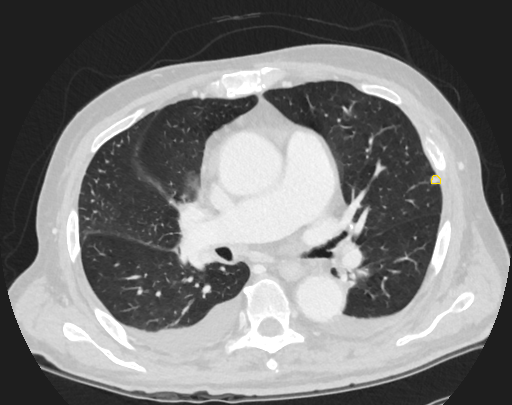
CT of the lungs, transverse slice, lung window settings.
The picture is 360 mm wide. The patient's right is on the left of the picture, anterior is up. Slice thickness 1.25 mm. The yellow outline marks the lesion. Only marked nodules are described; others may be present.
FINDINGS: This slice shows a nodule of about 6 mm in the mid zone of the left lung, against the costal pleura.
IMPRESSION: Nodule in the left mid lung, mean diameter 5 mm.